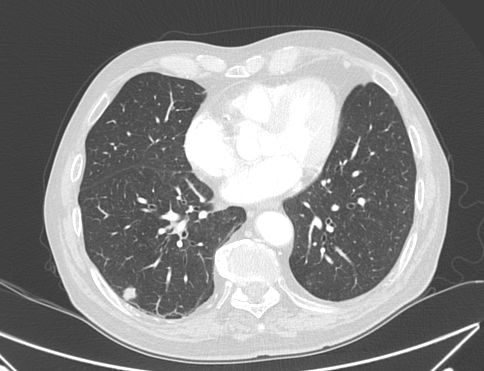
Chest CT, contrast-enhanced, axial slice at the level of the lower lung zones, lung window.
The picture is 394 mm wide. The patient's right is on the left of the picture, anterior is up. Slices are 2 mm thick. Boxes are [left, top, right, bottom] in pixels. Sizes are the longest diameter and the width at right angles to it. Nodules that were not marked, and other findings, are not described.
On this image: A solid nodule is seen in the right lower zone, posteriorly; it measures about 1.1 x 0.8 cm on this slice. Its bounding box is [125, 290, 135, 299].